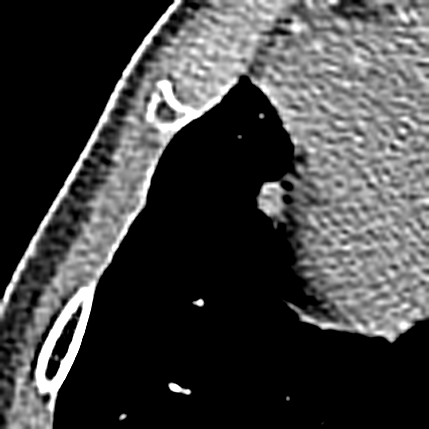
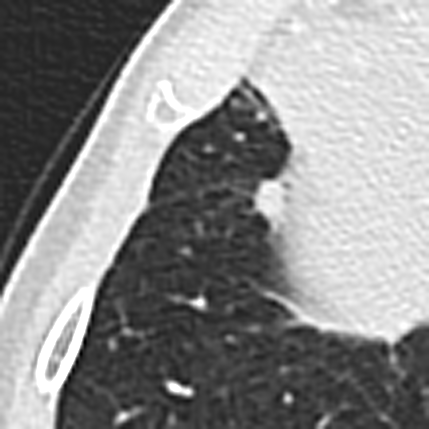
Thoracic CT, multiplanar views of a nodule.
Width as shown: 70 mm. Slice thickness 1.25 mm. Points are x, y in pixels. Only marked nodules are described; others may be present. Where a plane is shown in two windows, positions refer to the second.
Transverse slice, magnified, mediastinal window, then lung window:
There is a solid nodule in the lung, measuring about 6 mm. It is of uniform soft-tissue density and hides the vessels within it. Location on the image: (272, 204).
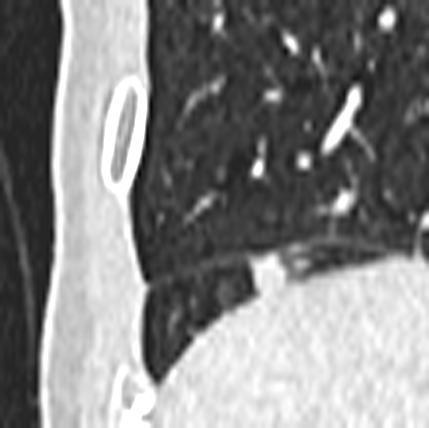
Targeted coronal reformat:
This plane shows a solid nodule of about 6 mm in the lung. Location on the image: (271, 275).
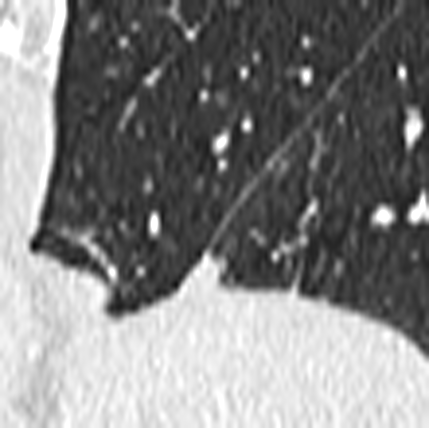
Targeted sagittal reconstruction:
This plane shows a solid nodule of about 7 x 5 mm in the lung. Location on the image: (206, 277).
Impression: Solid nodule in the lung. It has a volume of about 110 mm³ and a craniocaudal extent of 5 mm.